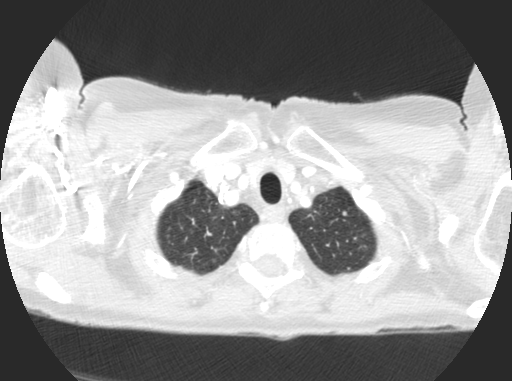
Chest CT with intravenous contrast, transverse slice, lung window (level -550, width 1400 HU).
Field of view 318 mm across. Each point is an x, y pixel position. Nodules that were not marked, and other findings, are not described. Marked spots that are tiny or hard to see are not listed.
This slice shows a nodule of about 0.3 x 0.2 cm in the upper zone of the left lung, subpleural. Distance to the pleura is about 7 mm. It lies at (344, 213).